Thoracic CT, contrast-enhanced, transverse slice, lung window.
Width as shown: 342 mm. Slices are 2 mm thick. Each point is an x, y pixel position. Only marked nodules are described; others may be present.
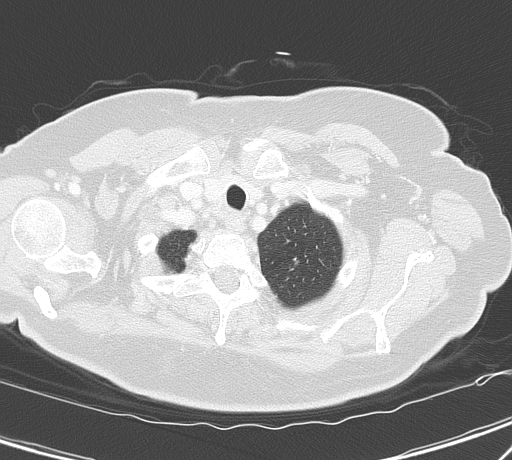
This slice shows a nodule of about 4 by 2 mm in the upper zone of the left lung. Position: (297, 263).